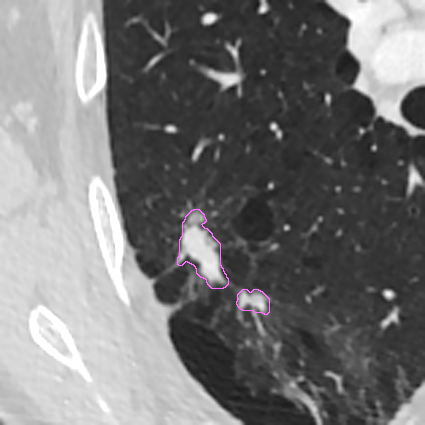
Thoracic CT, targeted transverse slice, lung window.
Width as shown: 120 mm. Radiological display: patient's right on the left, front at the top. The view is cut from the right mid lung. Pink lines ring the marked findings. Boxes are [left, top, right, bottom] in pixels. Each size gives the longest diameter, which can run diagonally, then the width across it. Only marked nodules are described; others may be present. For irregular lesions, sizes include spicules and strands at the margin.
Description: At least two nodules are seen on this slice. (1) Irregular nodule or cluster of touching nodules, 2.3 x 1.2 cm, in the right mid lung, peripheral, within [179, 211, 226, 286]. (2) Solid lung nodule, 0.9 x 0.6 cm, in the mid zone of the right lung, peripheral, within [238, 291, 267, 312].
Impression: Multiple pulmonary nodules, up to 2.3 cm here.